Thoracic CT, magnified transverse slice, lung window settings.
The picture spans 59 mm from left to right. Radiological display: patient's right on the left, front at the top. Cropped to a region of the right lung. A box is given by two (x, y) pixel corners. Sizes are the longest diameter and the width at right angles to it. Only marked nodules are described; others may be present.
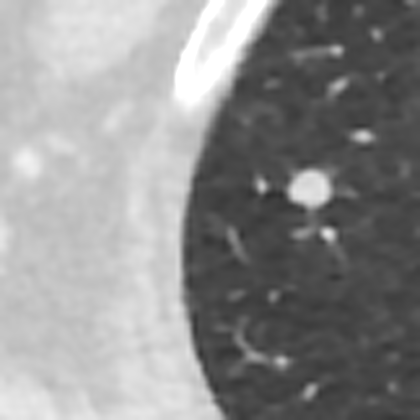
Solid nodule in the right lung, about 0.6 x 0.4 cm. Position: (296, 171)-(331, 201).